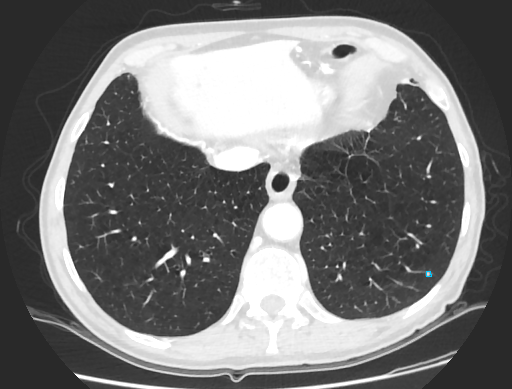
CT of the chest, contrast-enhanced, axial image, lung window (level -550, width 1400 HU).
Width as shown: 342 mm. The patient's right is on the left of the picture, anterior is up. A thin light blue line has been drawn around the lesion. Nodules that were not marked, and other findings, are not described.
FINDINGS: This slice shows a nodule of about 0.3 x 0.2 cm in the left basal zone, posteriorly, peripheral.
Summary: Nodule in the basal zone of the left lung, 0.3 cm in average diameter.